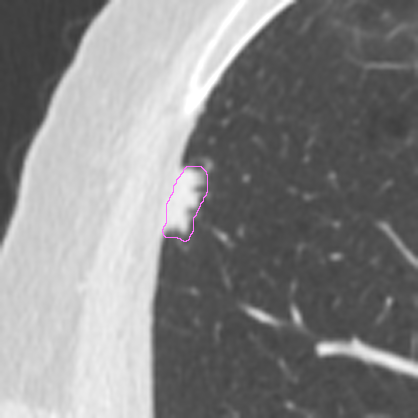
CT of the chest, axial slice, magnified, lung window.
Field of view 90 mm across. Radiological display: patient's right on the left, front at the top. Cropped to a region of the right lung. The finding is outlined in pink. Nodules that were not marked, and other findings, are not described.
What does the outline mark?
A lesion is seen in the right lung, in contact with the chest wall pleura; it measures about 16 x 8 mm on this slice.